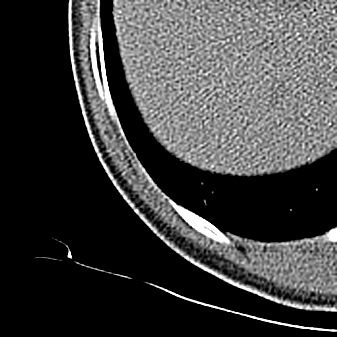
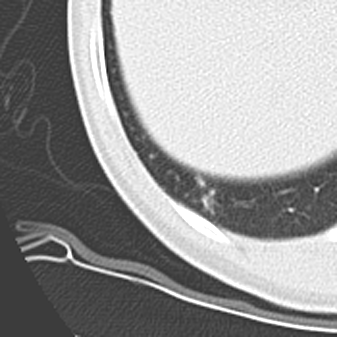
Chest CT, axial slice, magnified, shown in a soft-tissue window and a lung window.
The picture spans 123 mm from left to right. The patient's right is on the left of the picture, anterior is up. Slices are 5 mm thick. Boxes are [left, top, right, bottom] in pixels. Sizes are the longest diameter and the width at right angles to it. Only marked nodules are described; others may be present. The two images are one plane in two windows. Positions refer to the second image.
On this image: Two nodules are seen on this slice. (1) Nodule, 6 by 4 mm, within [194, 175, 207, 188]. (2) 11 by 7 mm nodule, within [198, 187, 217, 216].
Conclusion: Two pulmonary nodules, the largest 11 mm on this slice.